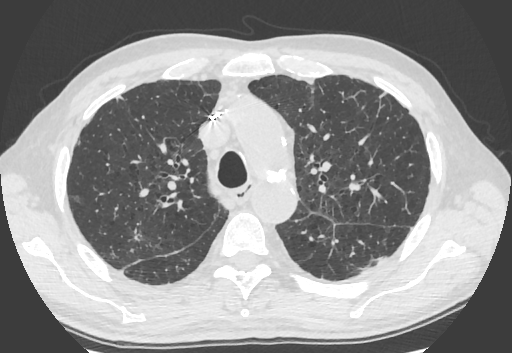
CT of the chest without contrast, series of six axial images, cranial to caudal, lung window settings.
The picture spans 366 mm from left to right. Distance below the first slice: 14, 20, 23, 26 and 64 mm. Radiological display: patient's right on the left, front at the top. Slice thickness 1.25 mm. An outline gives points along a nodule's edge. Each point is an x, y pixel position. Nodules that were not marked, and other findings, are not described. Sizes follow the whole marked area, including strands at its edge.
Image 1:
No marked nodule on this slice.
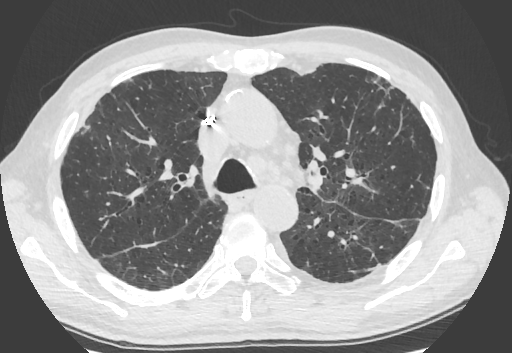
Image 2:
No nodule is marked on this slice.
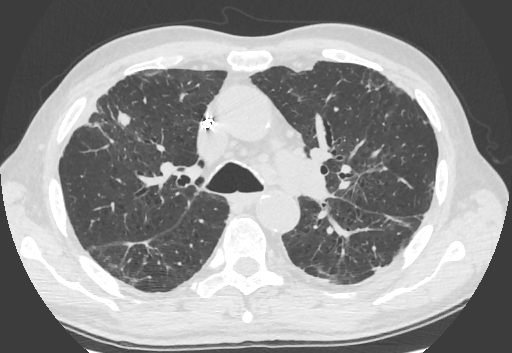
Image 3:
A solid pulmonary nodule is seen in the right lung, anterior; it measures about 13 x 10 mm on this slice. Its edge follows (118, 111) (117, 121) (125, 127) (129, 125) (131, 122) (131, 116) (121, 111).
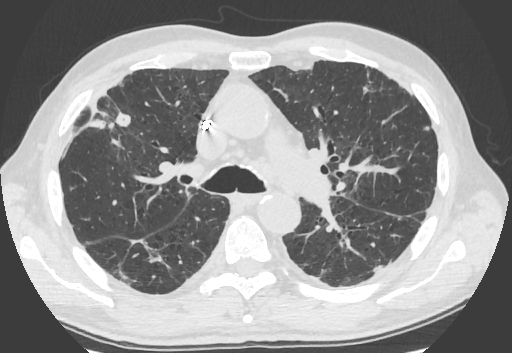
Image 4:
Two nodules are seen on this slice. (1) Solid pulmonary nodule, 20 x 17 mm, in the right lung, anterior, outline (95, 102) (90, 106) (91, 118) (85, 128) (103, 129) (106, 127) (106, 122) (103, 120) (95, 120) (94, 117) (98, 113) (102, 117) (106, 117) (109, 114) (100, 110). (2) Solid pulmonary nodule, 18 x 11 mm, in the right lung, anterior, outline (131, 118) (128, 115) (120, 112) (115, 119) (116, 122) (110, 123) (108, 127) (112, 129) (116, 124) (120, 126) (126, 126) (129, 124).
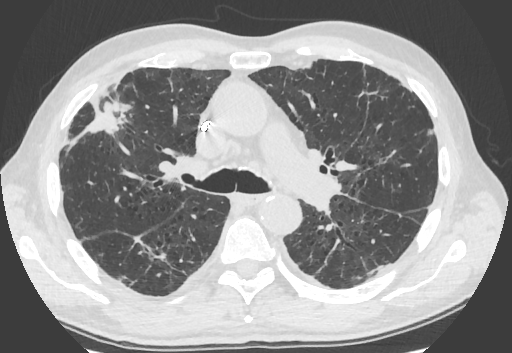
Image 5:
There is a solid mass in the right lung, anteriorly, measuring about 43 x 30 mm. It is dense throughout, with no ground-glass part. Its outline runs through (131, 106) (106, 102) (103, 113) (99, 106) (109, 96) (107, 89) (93, 101) (95, 115) (80, 137) (101, 131) (112, 135) (119, 131) (119, 127) (125, 122) (125, 112).
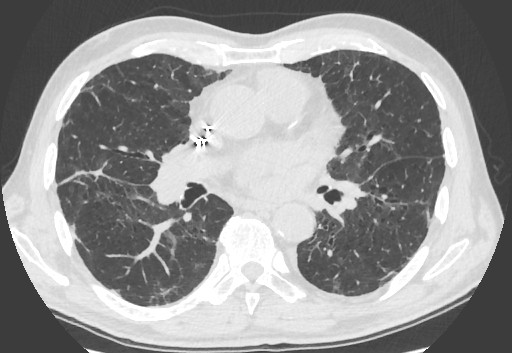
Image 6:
No marked nodule on this slice.
Conclusion: Multiple pulmonary lesions in the right lung.